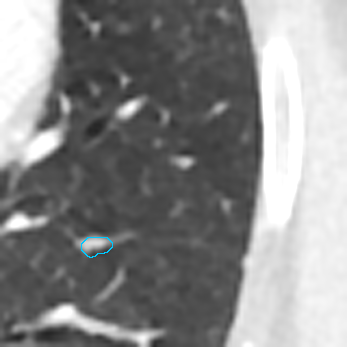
CT of the chest, targeted axial image, lung window.
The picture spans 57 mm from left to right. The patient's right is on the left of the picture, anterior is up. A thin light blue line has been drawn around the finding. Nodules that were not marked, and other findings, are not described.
This slice shows a lesion of about 0.5 x 0.3 cm in the lung.